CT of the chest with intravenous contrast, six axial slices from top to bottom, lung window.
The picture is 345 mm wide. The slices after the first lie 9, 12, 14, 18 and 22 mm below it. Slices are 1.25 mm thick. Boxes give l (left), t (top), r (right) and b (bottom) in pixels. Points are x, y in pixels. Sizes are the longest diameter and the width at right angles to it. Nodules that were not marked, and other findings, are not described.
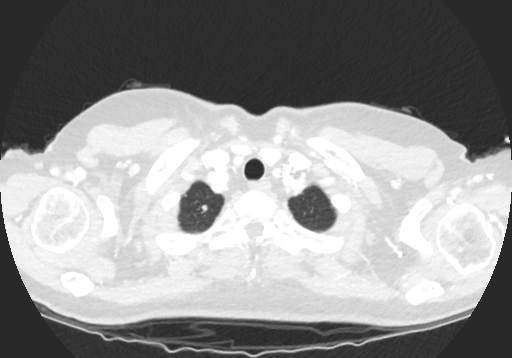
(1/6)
There is a pulmonary nodule in the upper zone of the right lung, measuring about 5 mm. Location on the image: l=202, t=205, r=208, b=211.
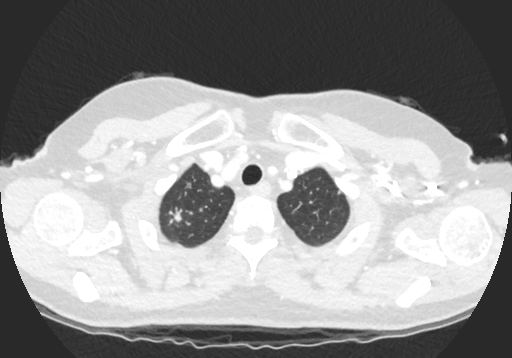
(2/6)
Three nodules are seen on this slice. (1) Pulmonary nodule, 7 by 5 mm, in the right upper zone, within l=174, t=212, r=181, b=222. (2) 5 by 3 mm pulmonary nodule in the right upper lung, anteriorly, subpleural, at (189, 184). (3) 3 mm pulmonary nodule in the left upper lung, in contact with the chest wall pleura, at (339, 192).
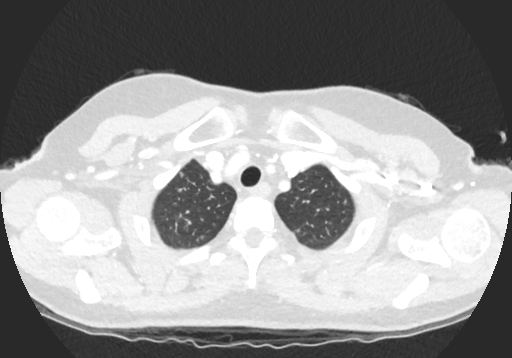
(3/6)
There are three pulmonary nodules on this slice. (1) Pulmonary nodule, 3 mm, in the right upper lung, close to the pleura, at (180, 190). (2) 4 mm pulmonary nodule in the right upper zone, anteriorly, at (181, 174). (3) Pulmonary nodule, 3 mm, in the left upper zone, posterior, at (298, 230).
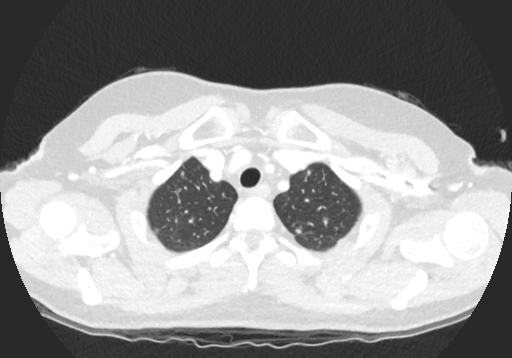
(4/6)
This slice shows four pulmonary nodules. (1) 5 by 3 mm pulmonary nodule in the right upper zone, anteriorly, subpleural, at (182, 172). (2) Pulmonary nodule, 6 mm, in the left upper lung, posterior, close to the pleura, within l=295, t=228, r=303, b=234. (3) 4 mm pulmonary nodule in the left upper zone, anterior, at (309, 171). (4) Pulmonary nodule, 4 mm, in the left upper zone, at (326, 220).
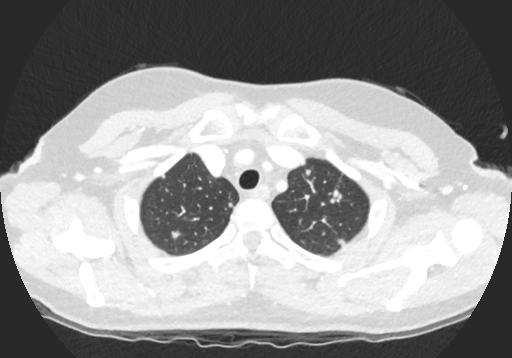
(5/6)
There are seven pulmonary nodules on this slice. (1) Pulmonary nodule, 3 mm, in the upper zone of the right lung, anterior, in contact with the chest wall pleura, at (163, 177). (2) Pulmonary nodule, 6 mm, in the right upper lung, posteriorly, within l=172, t=232, r=180, b=238. (3) Pulmonary nodule, 4 mm, in the right upper zone, at (230, 204). (4) Pulmonary nodule, 4 mm, in the left upper zone, anteriorly, at (308, 172). (5) 4 mm pulmonary nodule in the left upper lung, at (333, 201). (6) Pulmonary nodule, 7 by 5 mm, in the upper zone of the left lung, within l=333, t=190, r=342, b=198. (7) 5 mm pulmonary nodule in the left upper zone, posterior, abutting the pleura, within l=338, t=239, r=345, b=246.
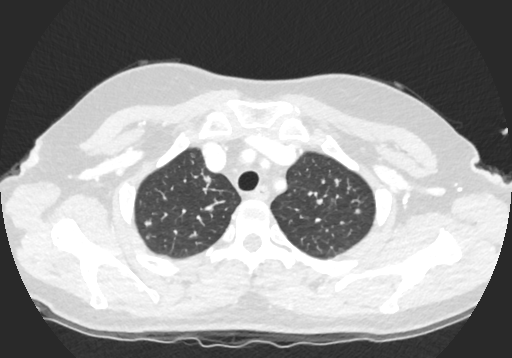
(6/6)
There are three pulmonary nodules on this slice. (1) 6 mm pulmonary nodule in the upper zone of the right lung, peripheral, within l=144, t=220, r=152, b=226. (2) 6 mm pulmonary nodule in the right upper zone, anteriorly, within l=204, t=175, r=210, b=182. (3) 5 mm pulmonary nodule in the left upper lung, close to the pleura, at (358, 211).
Summary: Multiple pulmonary nodules in both lungs.